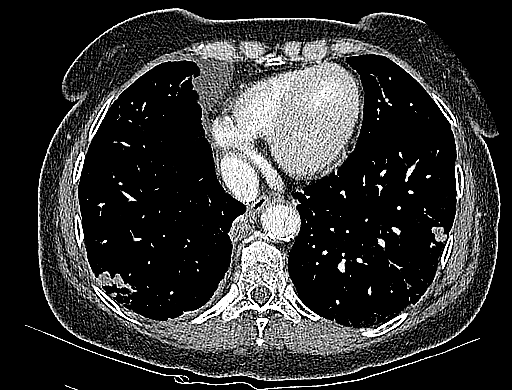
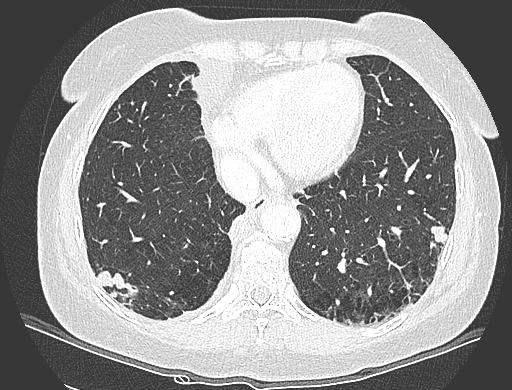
Thoracic CT, contrast-enhanced, axial slice, shown in a soft-tissue window and a lung window.
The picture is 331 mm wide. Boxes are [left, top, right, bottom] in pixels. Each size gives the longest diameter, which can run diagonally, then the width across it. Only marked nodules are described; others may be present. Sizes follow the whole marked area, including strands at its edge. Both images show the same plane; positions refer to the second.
- Findings: At least two nodules are seen on this slice. (1) Irregular nodule or cluster of touching nodules, 28 x 17 mm, in the right basal lung, posteriorly, in contact with the chest wall pleura, within [96, 270, 136, 298]. (2) Lung nodule, 14 x 10 mm, in the left lower zone, against the costal pleura, within [432, 227, 448, 245].
- Impression: Multiple pulmonary nodules in both lungs, up to 28 mm here.